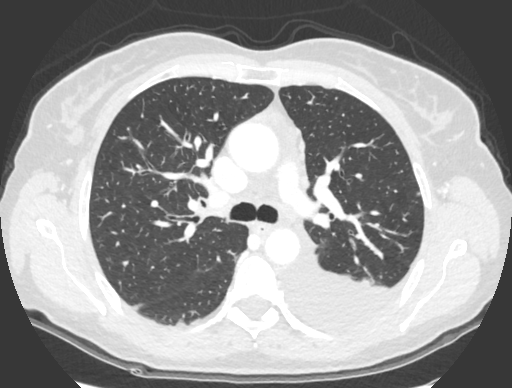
Chest CT, axial image, lung window (level -600, width 1500 HU).
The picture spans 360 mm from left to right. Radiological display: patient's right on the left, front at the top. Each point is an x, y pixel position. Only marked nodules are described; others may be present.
On this image: A nodule is seen in the left lung; it measures about 3 mm on this slice. Location on the image: (418, 194).